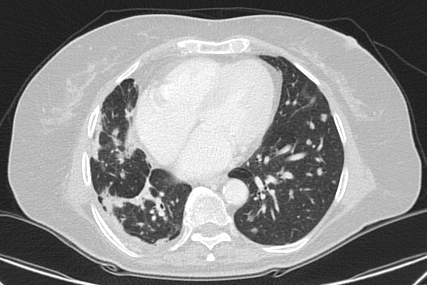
CT of the chest, contrast-enhanced, axial image, lung window settings.
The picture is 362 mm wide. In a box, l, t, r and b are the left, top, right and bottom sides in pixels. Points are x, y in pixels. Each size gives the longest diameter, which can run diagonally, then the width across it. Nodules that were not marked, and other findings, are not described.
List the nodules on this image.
This slice shows at least eight nodules. (1) Cluster of touching nodules or irregular nodule, 7 mm, in the lower zone of the left lung, posterior, away from the chest wall, within l=247, t=214, r=255, b=222. (2) Nodule, 7 mm, in the left lower zone, posterior, within l=250, t=227, r=258, b=234. (3) 6 x 4 mm nodule in the left lower zone, posteriorly, away from the chest wall, at (292, 192). (4) Nodule, 6 mm, in the left lower lung, away from the chest wall, within l=306, t=139, r=312, b=145. (5) 8 x 6 mm nodule in the lower zone of the left lung, peripheral, within l=307, t=121, r=315, b=130. (6) Nodule, 8 x 6 mm, in the left lower zone, within l=317, t=167, r=323, b=176. (7) 8 x 6 mm nodule in the left lower zone, subpleural, within l=321, t=114, r=327, b=122. (8) Nodule, 4 mm, in the lower zone of the left lung, at (334, 182).